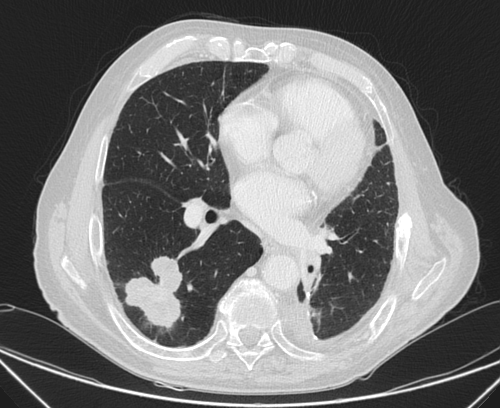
Thoracic CT with intravenous contrast, an overview slice, then enlarged views.
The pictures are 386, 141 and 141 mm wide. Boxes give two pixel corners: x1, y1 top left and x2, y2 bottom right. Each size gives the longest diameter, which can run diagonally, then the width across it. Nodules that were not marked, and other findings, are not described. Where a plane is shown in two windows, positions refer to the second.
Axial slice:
Solid mass in the right mid zone, posterior, subpleural, about 58 by 46 mm. Location on the image: x1=125 y1=255 x2=182 y2=329.
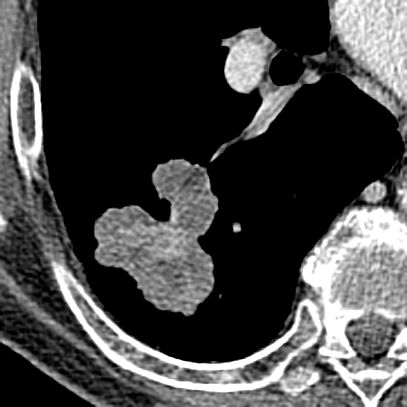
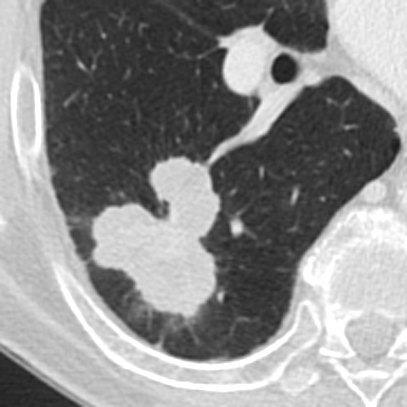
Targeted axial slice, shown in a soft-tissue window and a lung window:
Solid mass in the mid zone of the right lung, peripheral, about 58 by 46 mm. It is of uniform soft-tissue density and hides the vessels within it. It is of soft-tissue attenuation, about 20 HU. It lies within x1=92 y1=154 x2=220 y2=321.
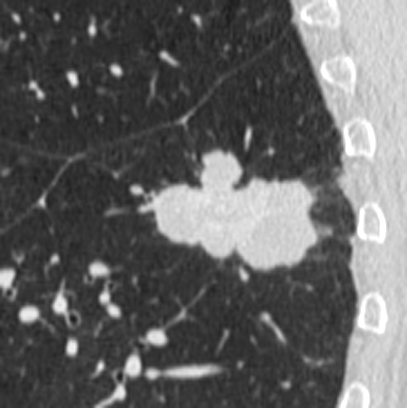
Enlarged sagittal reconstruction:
Solid mass in the right mid zone, about 61 by 39 mm. Its bounding box is x1=148 y1=148 x2=322 y2=268.
Impression: Solid mass in the mid zone of the right lung. It has a volume of about 37 mL and a craniocaudal extent of 42 mm.